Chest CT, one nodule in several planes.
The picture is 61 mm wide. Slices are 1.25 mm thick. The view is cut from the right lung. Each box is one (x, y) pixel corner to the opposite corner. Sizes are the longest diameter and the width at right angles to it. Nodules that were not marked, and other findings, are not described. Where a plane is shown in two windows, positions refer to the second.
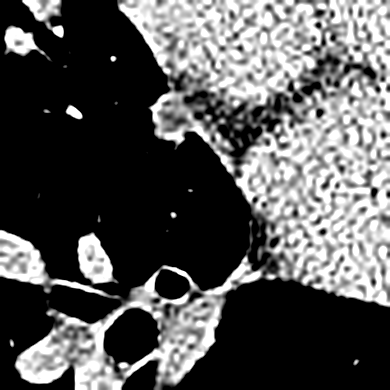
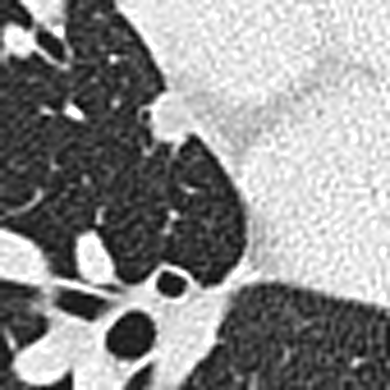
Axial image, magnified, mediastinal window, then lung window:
Ovoid solid nodule in the right lung, about 9 x 7 mm. It is of uniform soft-tissue density and hides the vessels within it. It lies within (151, 92) to (195, 150).
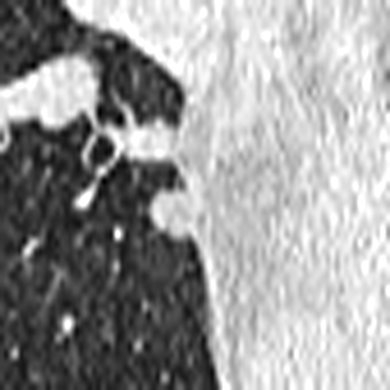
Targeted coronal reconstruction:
A rounded solid nodule is seen in the right lung; it measures about 7 mm on this plane. Position: (152, 191) to (194, 230).
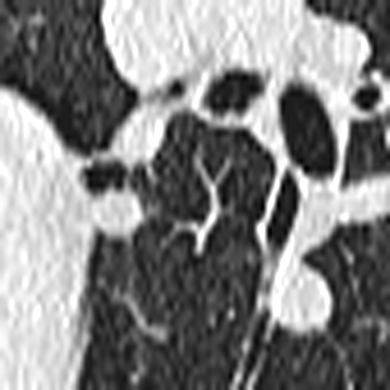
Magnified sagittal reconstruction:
There is a solid nodule in the right lung, measuring about 9 x 7 mm. Its bounding box is (93, 191) to (148, 230).
IMPRESSION: Solid nodule in the right lung. It has a volume of about 230 mm³ and a craniocaudal extent of 6 mm.